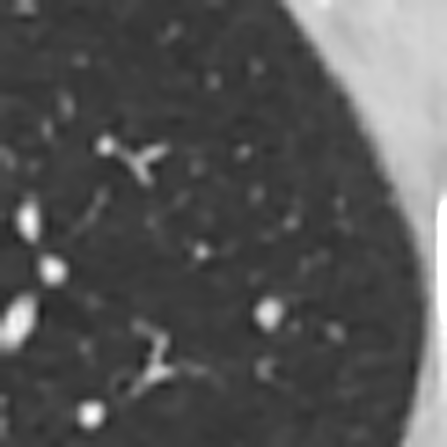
Chest CT, magnified axial slice, lung window (level -450, width 1500 HU).
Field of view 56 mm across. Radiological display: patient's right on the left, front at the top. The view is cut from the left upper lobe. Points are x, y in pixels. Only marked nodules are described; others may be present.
{"findings": "There is a nodule in the left upper lobe, measuring about 0.4 x 0.3 cm.", "position": "It lies at (275, 315)."}